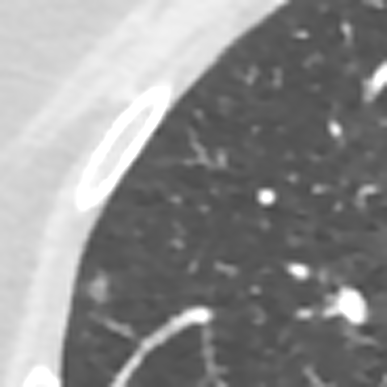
CT of the lungs, targeted transverse slice, lung window settings.
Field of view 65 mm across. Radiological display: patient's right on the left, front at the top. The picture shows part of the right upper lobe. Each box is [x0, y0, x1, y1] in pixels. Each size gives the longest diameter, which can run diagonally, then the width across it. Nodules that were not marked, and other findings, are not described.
This slice shows a nodule of about 0.5 x 0.3 cm in the right upper lobe, close to the pleura. Position: [93, 274, 108, 304].